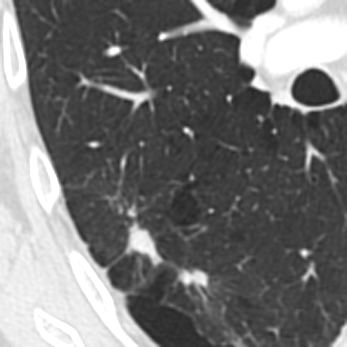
CT of the lungs, axial image, magnified, lung window (level -550, width 1400 HU).
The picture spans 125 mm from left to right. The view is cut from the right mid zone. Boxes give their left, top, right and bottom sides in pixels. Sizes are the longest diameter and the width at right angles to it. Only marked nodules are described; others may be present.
Two nodules are seen on this slice. (1) 18 x 10 mm solid lung nodule in the right mid lung, within left=129, top=223, right=161, bottom=266. (2) 11 x 8 mm solid lung nodule in the mid zone of the right lung, within left=178, top=268, right=208, bottom=288.